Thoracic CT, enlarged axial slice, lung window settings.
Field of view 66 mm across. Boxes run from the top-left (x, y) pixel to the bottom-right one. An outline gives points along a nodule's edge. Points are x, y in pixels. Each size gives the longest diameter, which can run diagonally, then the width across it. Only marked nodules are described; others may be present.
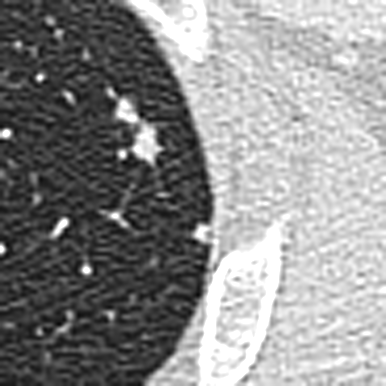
Description: Three nodules are seen on this slice. (1) Solid nodule, 4 mm, subpleural, outline 124,101 119,119 139,120 137,107. (2) Solid nodule, 7 by 5 mm, subpleural, within (134, 126) to (163, 167). (3) 3 mm nodule, against the costal pleura, within (197, 227) to (213, 242).
Impression: Three pulmonary nodules, the largest 7 mm on this slice.